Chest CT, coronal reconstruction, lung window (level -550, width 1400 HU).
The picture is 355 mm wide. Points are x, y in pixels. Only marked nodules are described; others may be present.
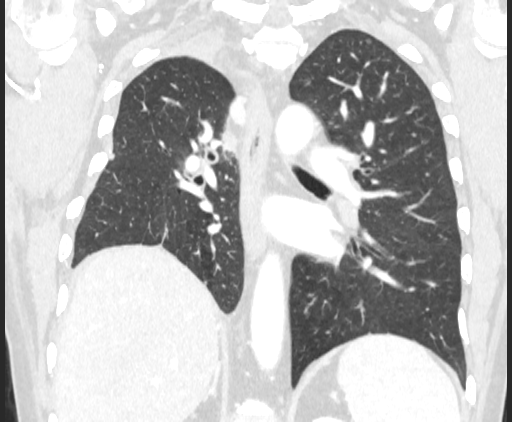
FINDINGS: Lung nodule in the right lung, about 5 by 3 mm. Position: (113, 157).